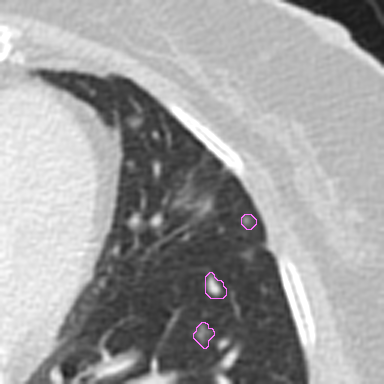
CT of the lungs, axial image, magnified, lung window (level -450, width 1500 HU).
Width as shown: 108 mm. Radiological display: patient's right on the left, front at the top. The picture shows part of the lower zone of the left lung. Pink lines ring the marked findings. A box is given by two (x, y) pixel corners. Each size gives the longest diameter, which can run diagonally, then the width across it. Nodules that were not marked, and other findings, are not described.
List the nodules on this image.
There are three pulmonary nodules on this slice. (1) 0.6 x 0.5 cm pulmonary nodule in the left lung, surrounded by aerated lung, within (195, 324)-(212, 346). (2) Pulmonary nodule, 0.7 x 0.5 cm, in the lower zone of the left lung, within (207, 274)-(224, 296). (3) Pulmonary nodule, 0.4 x 0.3 cm, in the left lung, within (243, 216)-(254, 227).